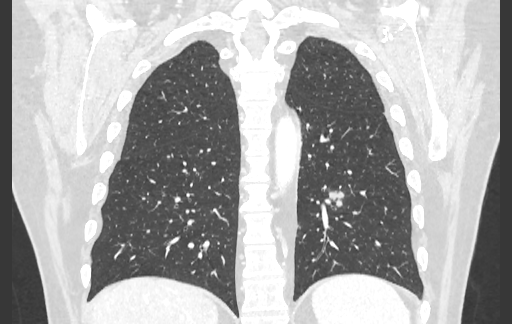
CT of the chest with intravenous contrast, coronal reconstruction, lung window settings.
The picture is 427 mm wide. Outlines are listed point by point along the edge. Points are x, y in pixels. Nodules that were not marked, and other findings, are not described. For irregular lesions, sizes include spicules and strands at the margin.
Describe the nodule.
There is a cluster of touching nodules or irregular nodule in the left lower lobe, measuring about 16 x 11 mm.
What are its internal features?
It is dense throughout, with no ground-glass part.
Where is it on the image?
Outline: (329, 192) (328, 195) (333, 200) (337, 201) (337, 206) (341, 206) (342, 204) (341, 198) (343, 197) (342, 192).